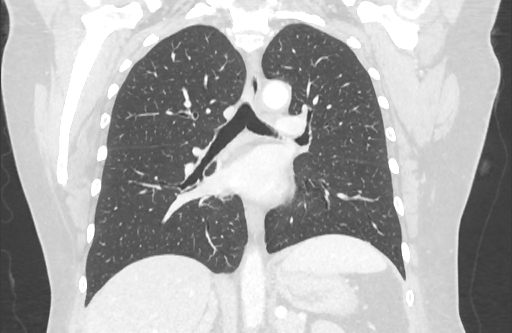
CT of the lungs with intravenous contrast, coronal reformat, lung window (level -600, width 1600 HU).
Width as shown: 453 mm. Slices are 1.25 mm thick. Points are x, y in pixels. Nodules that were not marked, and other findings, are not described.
There is a nodule in the apical zone of the right lung, measuring about 5 mm. Location on the image: (173, 55).